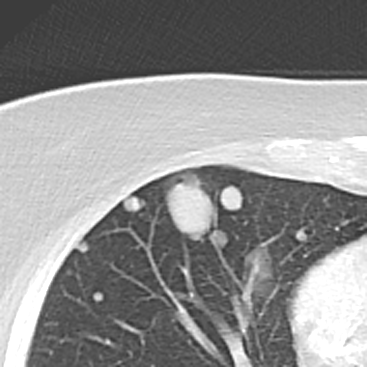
CT of the lungs, enlarged axial slice, lung window.
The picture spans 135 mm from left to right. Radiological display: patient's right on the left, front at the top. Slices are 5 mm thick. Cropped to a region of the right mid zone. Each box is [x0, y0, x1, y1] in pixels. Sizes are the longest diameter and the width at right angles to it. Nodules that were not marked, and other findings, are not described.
Description: There are six pulmonary nodules on this slice. (1) 4 mm pulmonary nodule in the right lung, against the costal pleura, within [81, 243, 88, 253]. (2) Pulmonary nodule, 5 mm, in the right lung, away from the chest wall, within [93, 291, 105, 302]. (3) 8 by 6 mm pulmonary nodule in the right lung, abutting the pleura, within [124, 197, 144, 213]. (4) Solid pulmonary nodule, 28 by 17 mm, in the mid zone of the right lung, within [167, 185, 229, 250]. (5) Pulmonary nodule, 10 by 8 mm, in the right lung, close to the pleura, within [222, 187, 242, 210]. (6) Pulmonary nodule, 5 mm, in the right lung, within [295, 232, 308, 242].
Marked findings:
Multiple pulmonary nodules, up to 28 mm here.